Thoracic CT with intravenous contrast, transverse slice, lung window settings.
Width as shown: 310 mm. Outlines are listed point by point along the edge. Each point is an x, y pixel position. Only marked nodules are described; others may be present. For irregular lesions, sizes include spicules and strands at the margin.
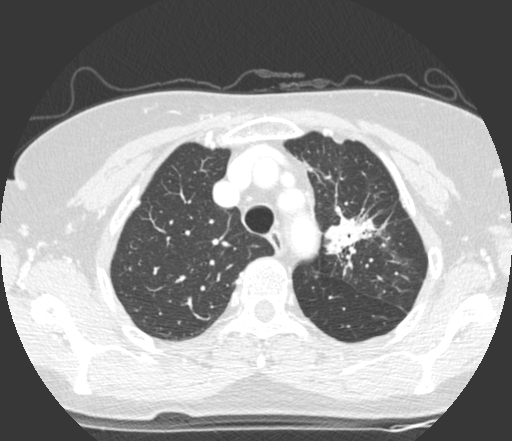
This slice shows a solid mass of about 3.3 x 2.1 cm in the left upper lung. Outline: 370,219 356,225 353,219 341,216 341,223 325,234 332,240 328,252 336,253 341,245 370,236 361,233 365,228 374,229.